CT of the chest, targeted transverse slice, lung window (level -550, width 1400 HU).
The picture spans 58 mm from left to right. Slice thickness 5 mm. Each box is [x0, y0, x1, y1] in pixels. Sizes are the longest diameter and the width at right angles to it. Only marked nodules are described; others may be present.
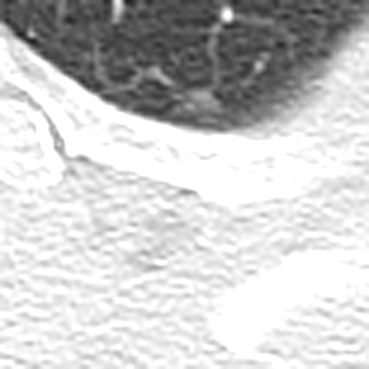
This slice shows a nodule of about 7 by 4 mm in the lung, in contact with the chest wall pleura. It lies within [185, 90, 226, 113].